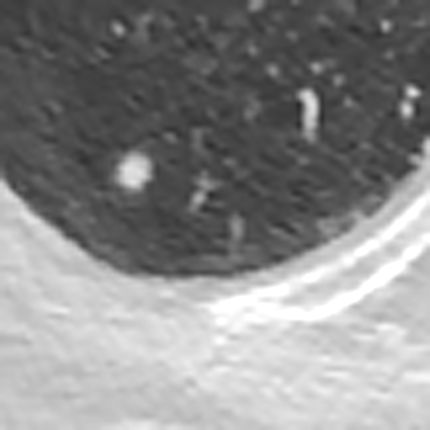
Thoracic CT, enlarged axial image, lung window settings.
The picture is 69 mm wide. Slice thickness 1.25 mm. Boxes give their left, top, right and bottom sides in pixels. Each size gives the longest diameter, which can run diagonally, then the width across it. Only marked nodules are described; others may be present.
{"findings": "There is a nodule in the lung, measuring about 5 by 3 mm.", "position": "left=127, top=165, right=147, bottom=190."}